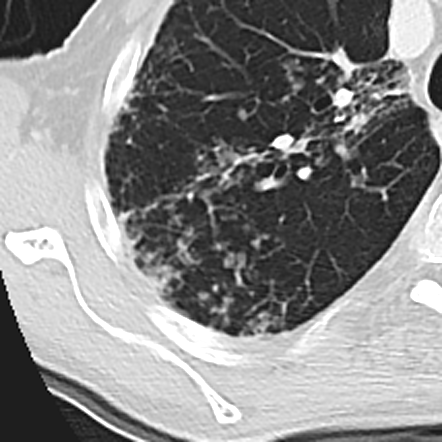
CT of the lungs, seven magnified axial slices from top to bottom, lung window (level -450, width 1500 HU).
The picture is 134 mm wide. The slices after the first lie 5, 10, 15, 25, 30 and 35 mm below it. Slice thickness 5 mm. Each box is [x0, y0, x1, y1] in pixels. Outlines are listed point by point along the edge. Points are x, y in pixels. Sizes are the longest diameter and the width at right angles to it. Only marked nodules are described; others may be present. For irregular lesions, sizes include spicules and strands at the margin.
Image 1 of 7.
This slice shows at least seven lesions. (1) 32 x 12 mm group of merging nodules or irregular mass, outline 120,215 124,246 134,273 175,303 166,293 166,286 177,274 176,268 155,250 145,250 143,235 135,234 130,239 129,213. (2) 9 x 4 mm nodule, within [176, 238, 195, 263]. (3) 4 mm nodule, subpleural, within [198, 291, 211, 301]. (4) 10 x 6 mm cluster of touching nodules or irregular nodule, within [211, 295, 232, 327]. (5) 8 x 6 mm nodule, surrounded by aerated lung, within [221, 252, 245, 272]. (6) 11 x 7 mm nodule, in contact with the chest wall pleura, within [242, 310, 278, 334]. (7) 17 x 6 mm irregular nodule or cluster of touching nodules, away from the chest wall, outline 368,114 354,116 341,135 344,141 335,147 335,154 344,163 348,162 346,141 369,120.
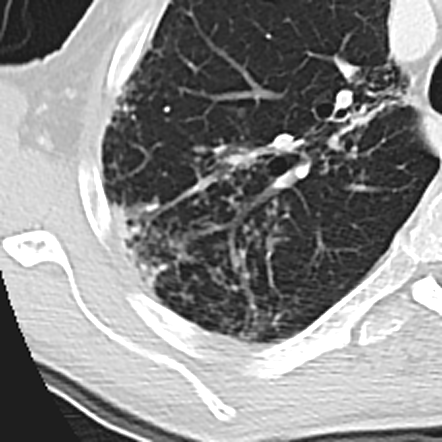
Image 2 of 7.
At least two nodules are seen on this slice. (1) 28 x 15 mm irregular nodule or cluster of touching nodules, outline 114,207 114,220 135,268 151,288 157,287 168,263 149,258 133,246 142,219 156,205 156,201. (2) Nodule, 15 x 7 mm, within [222, 149, 267, 175].
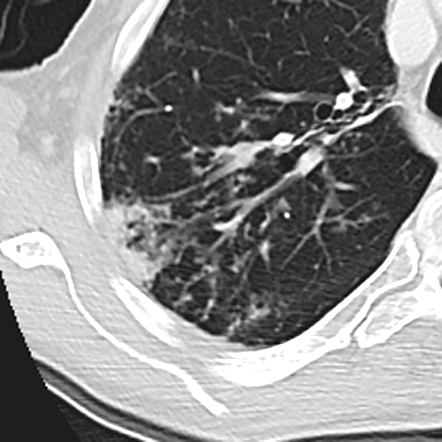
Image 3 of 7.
This slice shows at least two nodules. (1) 30 x 21 mm lesion, within [103, 197, 179, 288]. (2) Cluster of touching nodules or irregular nodule, 19 x 10 mm, surrounded by aerated lung, outline 272,140 246,143 233,149 217,149 216,155 229,160 224,176 251,166.
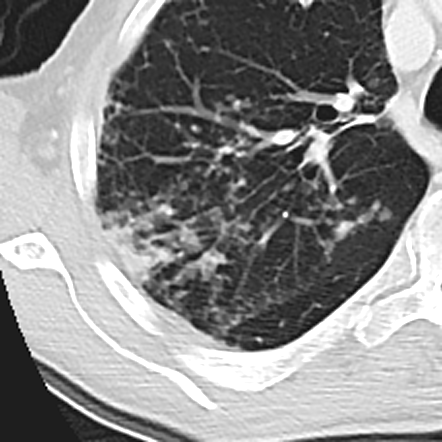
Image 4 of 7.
Group of merging nodules or irregular mass in the lung, about 41 x 27 mm. Location on the image: [99, 200, 227, 286].
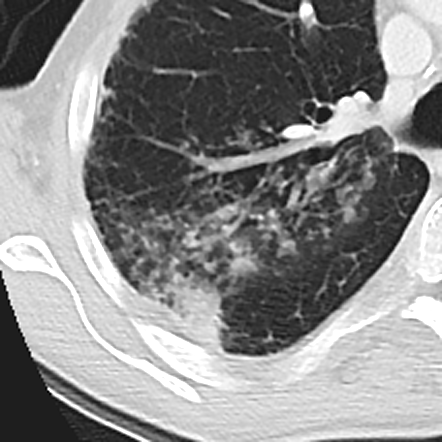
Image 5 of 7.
A lesion is seen in the lung, in contact with the chest wall pleura; it measures about 38 x 20 mm on this slice. Position: [128, 258, 224, 352].
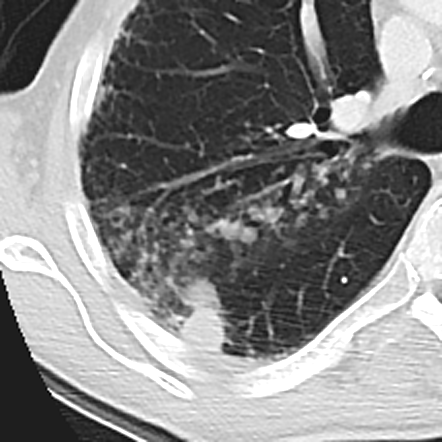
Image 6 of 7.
Group of merging nodules or irregular mass in the lung, about 46 x 43 mm. Position: [126, 204, 261, 350].
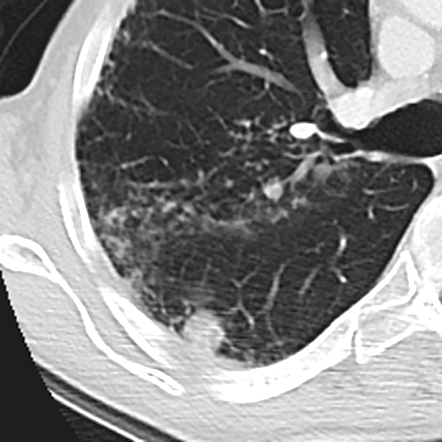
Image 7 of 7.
A lesion is seen in the lung; it measures about 15 x 13 mm on this slice. Location on the image: [180, 310, 224, 354].
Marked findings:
These slices show multiple lesions.